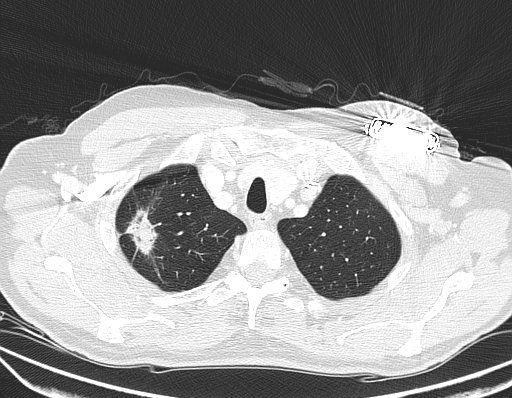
CT of the lungs, contrast-enhanced, whole-chest slice followed by magnified views.
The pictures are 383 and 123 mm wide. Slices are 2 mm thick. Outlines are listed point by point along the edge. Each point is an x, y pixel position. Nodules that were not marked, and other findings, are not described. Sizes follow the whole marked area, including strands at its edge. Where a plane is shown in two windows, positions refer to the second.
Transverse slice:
This slice shows a solid lung mass of about 3.9 x 2.8 cm in the right upper lobe. Its edge follows 139,207 125,233 133,235 134,237 132,240 139,251 150,258 155,251 155,246 159,238 158,232 152,229 161,222 153,224 148,218 148,207.
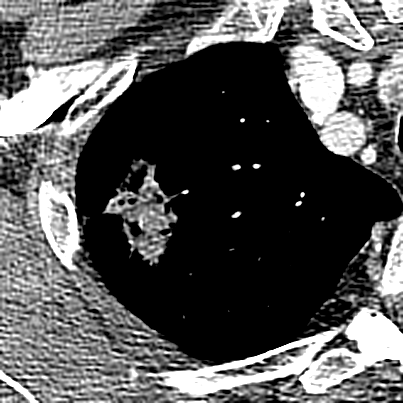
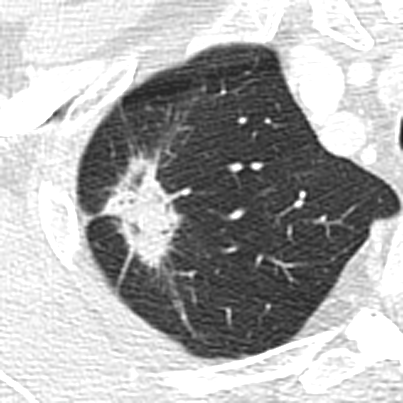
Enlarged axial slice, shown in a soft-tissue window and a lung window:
The lung mass measures about 3.9 x 2.8 cm here. Outline: 136,150 101,215 123,223 119,233 136,260 162,277 176,258 178,240 186,226 183,212 170,203 191,189 171,192 159,178 159,152.
IMPRESSION: Solid lung mass in the right upper lobe, up to 3.9 cm on these images. A lung mass over 3 cm is treated as cancer until proven otherwise and usually needs PET/CT and tissue sampling.